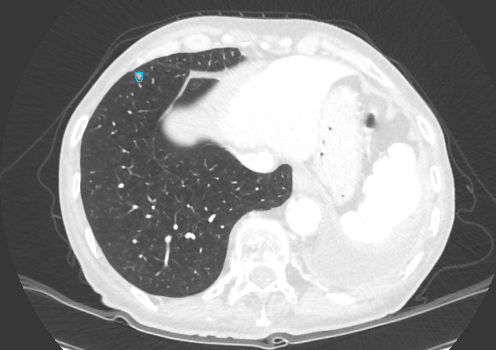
Thoracic CT, contrast-enhanced, transverse slice, lung window.
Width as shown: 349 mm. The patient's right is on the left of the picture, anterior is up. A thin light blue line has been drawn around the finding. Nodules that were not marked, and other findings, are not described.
Solid lung nodule in the right lung, anterior, peripheral, about 6 mm.